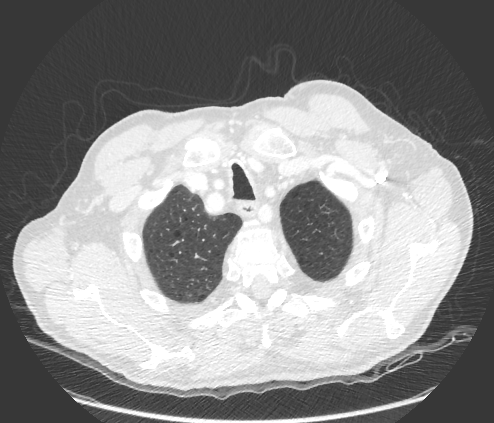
Thoracic CT with intravenous contrast, series of four axial images, cranial to caudal, lung window settings.
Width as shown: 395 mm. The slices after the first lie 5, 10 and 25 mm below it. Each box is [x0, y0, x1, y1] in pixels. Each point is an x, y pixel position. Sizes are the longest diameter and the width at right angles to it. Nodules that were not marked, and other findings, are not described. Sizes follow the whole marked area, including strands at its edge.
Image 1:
No marked nodule on this slice.
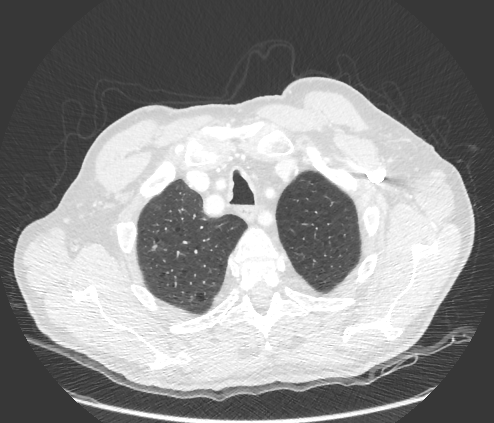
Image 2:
No marked nodule on this slice.
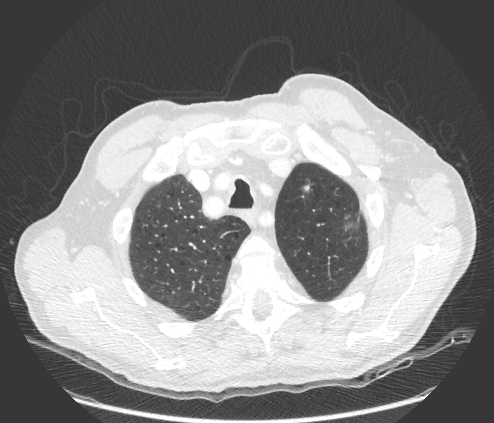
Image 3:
Solid lung nodule in the left apical lung, anteriorly, about 3 mm. It is larger on the slices below. It lies at (308, 186).
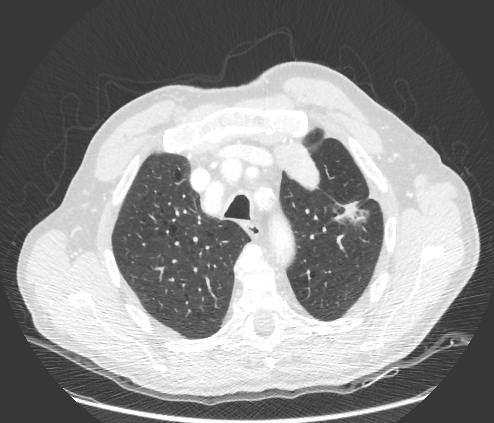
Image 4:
There are two pulmonary lesions on this slice. (1) Solid lung mass, 47 by 25 mm, in the left upper zone, within [277, 144, 319, 190]. (2) Solid lung nodule, 18 by 15 mm, in the upper zone of the left lung, peripheral, within [344, 202, 363, 217].
Summary: These slices show three lesions in the left lung.